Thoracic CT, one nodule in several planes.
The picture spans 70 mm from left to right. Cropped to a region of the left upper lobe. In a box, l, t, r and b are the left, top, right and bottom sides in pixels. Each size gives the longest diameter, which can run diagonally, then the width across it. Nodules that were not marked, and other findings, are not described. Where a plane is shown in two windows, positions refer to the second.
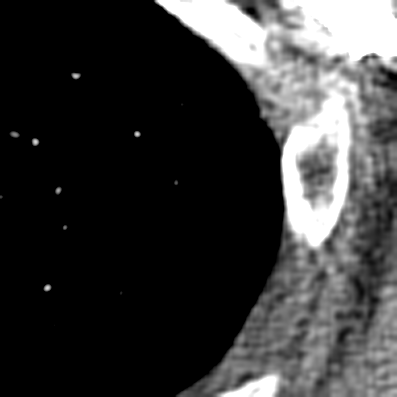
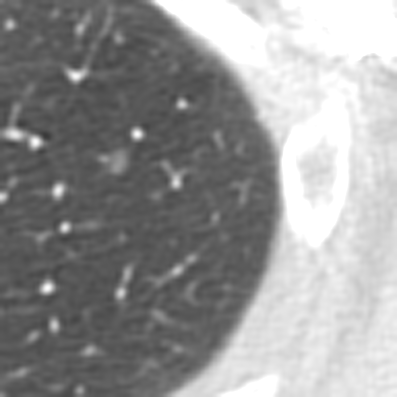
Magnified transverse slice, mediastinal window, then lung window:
Nodule in the left upper lobe, away from the chest wall, about 0.5 x 0.3 cm. Position: l=112, t=149, r=131, b=177.
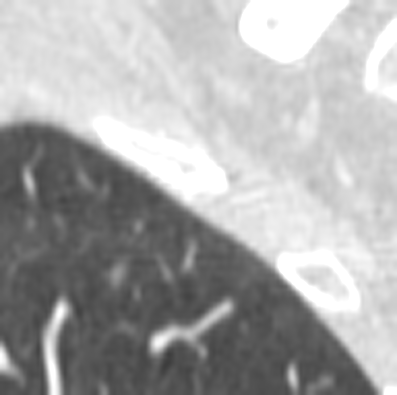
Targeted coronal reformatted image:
A nodule is seen in the left upper lobe; it measures about 0.3 x 0.3 cm on this plane. Its bounding box is l=112, t=265, r=127, b=281.
Conclusion: Nodule in the left upper lobe. It has a volume of about 33 mm³ and a craniocaudal extent of 3 mm.